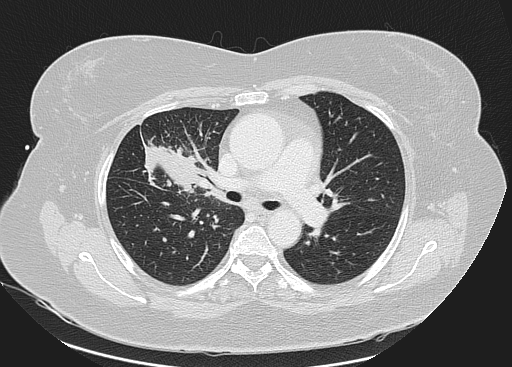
Chest CT with intravenous contrast, axial slice, lung window (level -450, width 1500 HU).
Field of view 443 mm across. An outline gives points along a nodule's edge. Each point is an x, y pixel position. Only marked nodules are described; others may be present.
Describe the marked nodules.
Two lesions are seen on this slice. (1) Nodule, 0.5 x 0.5 cm, in the mid zone of the right lung, posterior, surrounded by aerated lung, at (164, 240). (2) 5.5 x 3.4 cm solid mass in the right lung, outline 146,147 144,166 149,172 160,166 184,190 197,184 200,170 191,155 183,156 180,148 176,151 172,147.